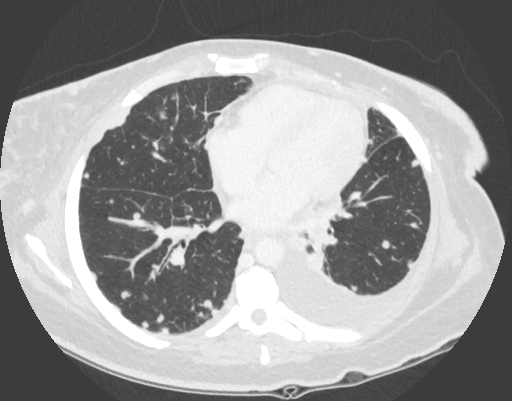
Thoracic CT, contrast-enhanced, transverse slice, lung window (level -600, width 1600 HU).
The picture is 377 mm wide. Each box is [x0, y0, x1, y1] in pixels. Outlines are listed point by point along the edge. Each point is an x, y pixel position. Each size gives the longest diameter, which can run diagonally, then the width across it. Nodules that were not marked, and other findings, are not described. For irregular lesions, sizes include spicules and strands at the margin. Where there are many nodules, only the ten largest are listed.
Findings: At least 12 nodules are seen on this slice. (1) 0.6 x 0.5 cm nodule in the lower zone of the right lung, abutting the pleura, within [82, 173, 89, 179]. (2) 0.8 x 0.7 cm nodule in the lower zone of the right lung, posteriorly, close to the pleura, within [120, 290, 129, 299]. (3) 0.9 x 0.5 cm nodule in the right lung, posterior, against the costal pleura, within [141, 322, 152, 327]. (4) Cluster of touching nodules or irregular nodule, 0.9 x 0.6 cm, in the right lung, posteriorly, in contact with the chest wall pleura, within [154, 315, 164, 324]. (5) Nodule, 0.7 x 0.6 cm, in the lower zone of the right lung, anterior, within [160, 109, 167, 118]. (6) Nodule, 0.7 x 0.5 cm, in the right lung, posteriorly, abutting the pleura, within [161, 327, 168, 333]. (7) Irregular nodule or cluster of touching nodules, 1.7 x 1.3 cm, in the right lower zone, posterior, outline 197,316 202,317 202,309 205,307 209,310 212,316 216,315 219,312 213,308 210,300 205,300 202,303 202,310 198,313. (8) Nodule, 0.6 x 0.4 cm, in the left lower zone, posteriorly, within [351, 287, 357, 292]. (9) Nodule, 0.7 x 0.6 cm, in the lower zone of the left lung, posterior, away from the chest wall, within [383, 240, 389, 248]. (10) Nodule, 0.7 x 0.4 cm, in the left lower zone, abutting the pleura, within [412, 161, 418, 169].
Conclusion: Multiple pulmonary nodules in both lungs, up to 1.7 cm here.